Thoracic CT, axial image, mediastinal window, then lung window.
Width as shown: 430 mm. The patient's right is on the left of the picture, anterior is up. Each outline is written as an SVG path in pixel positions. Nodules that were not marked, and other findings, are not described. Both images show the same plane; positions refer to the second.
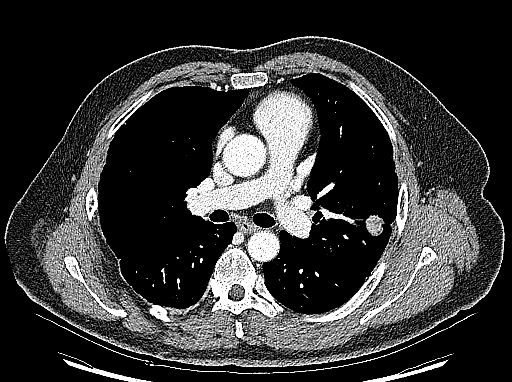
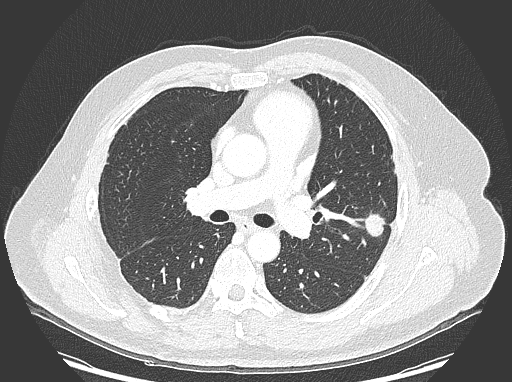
- Findings: A solid nodule is seen in the mid zone of the left lung, subpleural; it measures about 20 x 17 mm on this slice.
- Appearance: It is dense throughout, with no ground-glass part. On the soft-tissue window it remains visible, about 70 HU. It lies about 4 mm from the chest wall pleura.
- Position: Its edge follows M371 214L367 217L365 223L368 232L372 236L376 237L383 230V226L385 224V221L380 216Z.
- Impression: Left mid zone: solid nodule, 20 mm.